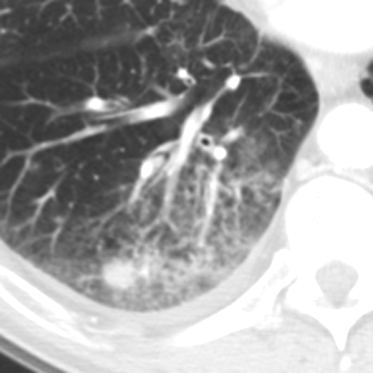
Chest CT, seven magnified axial slices from top to bottom, lung window settings.
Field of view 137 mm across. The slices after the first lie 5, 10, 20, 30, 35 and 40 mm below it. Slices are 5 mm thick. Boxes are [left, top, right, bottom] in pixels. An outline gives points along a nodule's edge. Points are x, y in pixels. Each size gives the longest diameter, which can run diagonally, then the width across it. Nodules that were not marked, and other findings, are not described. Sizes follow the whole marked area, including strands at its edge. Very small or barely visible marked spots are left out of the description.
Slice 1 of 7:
This slice shows two pulmonary nodules. (1) 1.5 x 1.4 cm solid nodule, outline 106,260 100,270 104,281 112,289 131,290 139,278 139,265 126,256 116,256. (2) 0.4 x 0.4 cm nodule, within [361, 71, 370, 80].
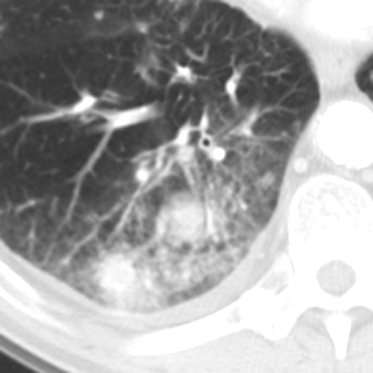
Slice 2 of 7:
Two nodules are seen on this slice. (1) Solid nodule, 2.5 x 1.8 cm, outline 96,268 94,279 114,303 142,307 152,305 156,301 159,293 156,282 150,273 137,271 128,256 118,254 106,258. (2) Solid nodule, 1.4 x 1.4 cm, outline 181,204 171,212 169,227 177,237 183,239 197,237 205,225 205,213 197,204.
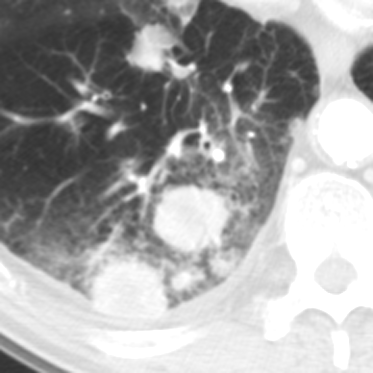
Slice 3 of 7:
This slice shows five pulmonary nodules. (1) 2.8 x 1.9 cm solid nodule, outline 102,266 92,288 92,300 95,303 133,312 157,312 166,306 166,289 150,267 124,258 108,260. (2) 1.9 x 1.7 cm nodule, away from the chest wall, outline 147,23 137,31 131,43 131,64 158,74 166,66 166,55 172,48 172,41 168,31 158,25. (3) 1.3 x 0.7 cm nodule, outline 205,273 192,267 184,269 176,274 173,287 185,287 197,282. (4) 2.7 x 2.4 cm solid nodule, outline 207,190 192,188 166,196 158,210 158,230 182,251 198,251 206,245 218,246 220,230 228,217 228,211 224,208 223,200. (5) 0.9 x 0.8 cm nodule, outline 220,254 212,268 227,274 233,270 234,260 231,256.
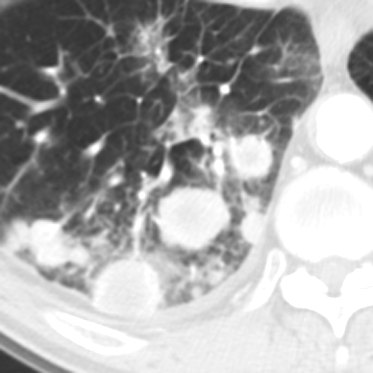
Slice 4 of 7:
This slice shows at least seven nodules. (1) 3.3 x 1.7 cm group of merging nodules or irregular mass, outline 6,233 8,247 27,247 43,266 71,264 83,273 91,262 91,254 83,244 71,247 66,244 56,223 39,221 29,232 18,223. (2) Solid nodule, 2.7 x 2.0 cm, outline 89,283 90,295 95,305 112,309 143,309 156,301 161,280 139,260 119,258 105,265. (3) Nodule, 1.6 x 1.4 cm, outline 160,18 143,25 133,37 133,51 156,61 166,56 166,22 160,21. (4) 2.8 x 2.5 cm solid nodule, outline 181,188 170,192 160,204 162,243 176,253 198,253 204,249 208,250 228,225 230,211 209,188. (5) Nodule, 0.8 x 0.5 cm, outline 221,265 208,271 206,278 209,281 215,282 224,273. (6) 2.1 x 1.9 cm nodule, outline 265,140 240,138 231,144 229,158 236,175 237,189 245,189 250,182 267,178 274,168 274,149. (7) Nodule, 1.9 x 1.0 cm, outline 244,192 240,198 244,210 240,232 248,243 252,243 266,224 266,216 259,210 262,202 256,196.
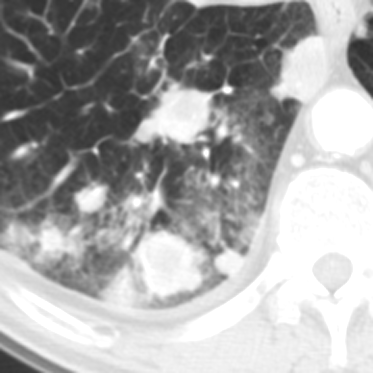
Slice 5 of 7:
There are six pulmonary lesions on this slice. (1) Nodule, 1.3 x 1.0 cm, outline 43,232 43,253 72,250 74,246 72,239 64,244 62,235 58,231 52,229. (2) Nodule, 1.0 x 0.8 cm, surrounded by aerated lung, outline 101,187 86,190 79,195 79,201 84,209 93,209 103,200. (3) Solid mass, 3.7 x 2.4 cm, outline 201,253 172,235 154,235 135,254 144,293 136,289 128,269 110,288 110,297 136,303 141,295 152,299 193,289 201,279 193,267 201,262. (4) Nodule, 3.0 x 2.0 cm, away from the chest wall, outline 210,95 196,94 188,90 177,90 166,94 157,111 142,124 140,134 144,137 168,137 179,143 193,141 195,133 203,127. (5) 1.1 x 1.0 cm nodule, outline 213,254 219,256 215,265 230,278 245,266 245,258 231,250 220,255. (6) 2.6 x 1.6 cm nodule, outline 322,39 316,38 305,42 292,55 281,85 281,95 289,95 306,103 322,87 328,77.
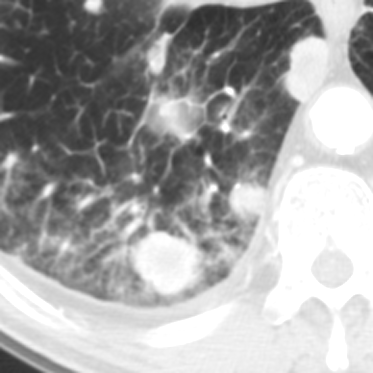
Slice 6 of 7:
This slice shows at least six nodules. (1) 1.7 x 0.8 cm nodule, surrounded by aerated lung, outline 172,33 162,35 150,49 150,62 155,75 162,74 166,70 166,53 174,41. (2) Solid nodule, 2.8 x 2.2 cm, outline 133,254 139,272 145,278 149,278 156,289 162,293 177,293 187,289 208,272 201,256 201,247 172,235 154,235. (3) Nodule, 2.4 x 2.0 cm, away from the chest wall, outline 160,87 156,104 150,114 150,129 156,135 170,137 183,143 197,139 205,121 203,109 198,101 186,92 175,92. (4) Nodule, 1.2 x 0.7 cm, outline 241,246 234,242 226,244 217,255 216,268 231,266 243,254. (5) 1.6 x 1.4 cm nodule, outline 244,183 231,192 229,206 235,213 235,220 250,222 258,218 266,191 260,186. (6) Nodule, 2.4 x 1.5 cm, outline 318,38 304,37 292,47 285,89 295,99 302,99 316,87 326,69 328,45.
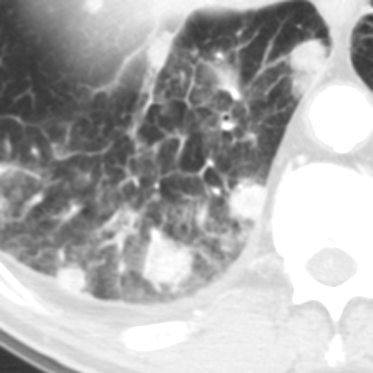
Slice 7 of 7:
There are four pulmonary nodules on this slice. (1) Nodule, 1.2 x 0.8 cm, in contact with the chest wall pleura, outline 87,282 87,273 82,266 65,267 58,271 67,282 75,285 84,285. (2) Solid nodule, 2.3 x 2.0 cm, outline 152,229 142,275 148,281 160,285 178,285 188,281 193,270 193,254 187,248. (3) 1.6 x 1.4 cm nodule, outline 243,181 237,186 231,198 231,212 239,220 256,220 264,203 264,187. (4) 2.3 x 1.2 cm nodule, outline 316,38 299,48 292,57 292,67 295,70 309,73 308,77 297,75 294,78 294,92 297,97 310,86 322,61 326,59 328,47.
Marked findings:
These slices show multiple lesions.